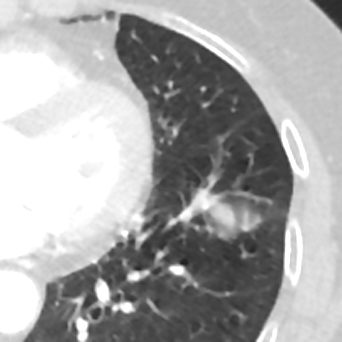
CT of the lungs, targeted transverse slice, lung window settings.
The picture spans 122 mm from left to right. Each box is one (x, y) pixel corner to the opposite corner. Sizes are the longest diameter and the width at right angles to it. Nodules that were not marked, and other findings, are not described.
Solid nodule in the lung, about 19 by 15 mm. Position: (210, 201) to (262, 241).